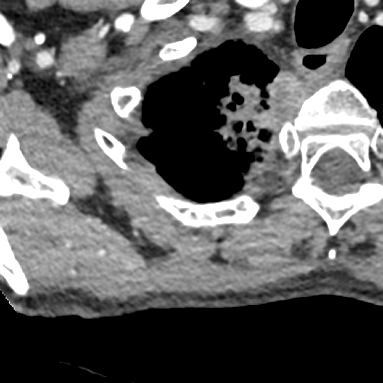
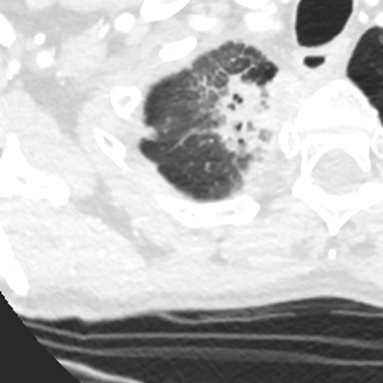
CT of the chest, axial slice, magnified, mediastinal window, then lung window.
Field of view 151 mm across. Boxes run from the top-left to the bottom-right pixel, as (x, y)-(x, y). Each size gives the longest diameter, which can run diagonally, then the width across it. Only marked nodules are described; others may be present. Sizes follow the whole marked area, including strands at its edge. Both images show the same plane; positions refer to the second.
{"findings": "A mass is seen in the lung; it measures about 5.2 x 3.6 cm on this slice.", "position": "It lies within (217, 69)-(303, 199).", "impression": "Mass in the lung, 5.2 cm."}